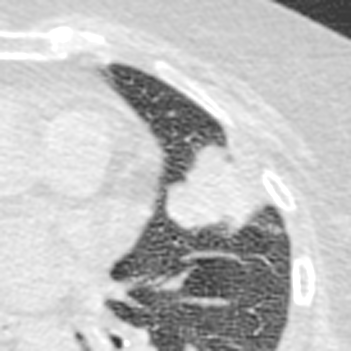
Thoracic CT, series of five enlarged axial images, cranial to caudal, lung window settings.
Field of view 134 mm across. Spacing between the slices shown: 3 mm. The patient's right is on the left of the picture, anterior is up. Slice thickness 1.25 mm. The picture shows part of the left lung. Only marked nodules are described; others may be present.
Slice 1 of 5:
Solid mass in the left lung, abutting the pleura, about 42 x 41 mm. It is of uniform soft-tissue density and hides the vessels within it.
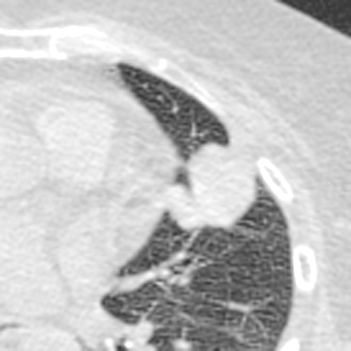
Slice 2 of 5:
The mass measures about 41 x 32 mm here.
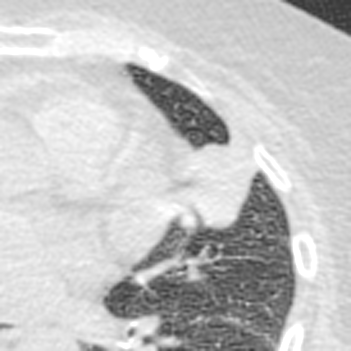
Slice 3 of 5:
It measures about 38 x 35 mm on this slice.
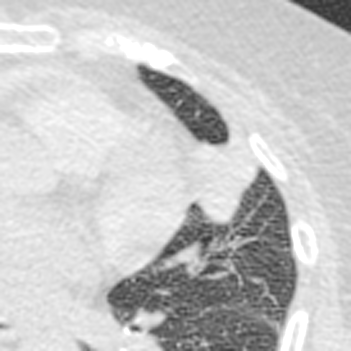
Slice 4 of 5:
At this level it is about 40 x 27 mm.
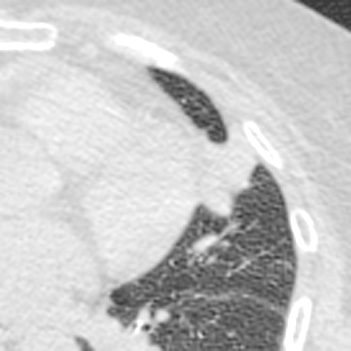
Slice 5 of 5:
At this level it is about 35 x 27 mm.
Summary: Solid mass in the left lung, up to 42 mm on these images.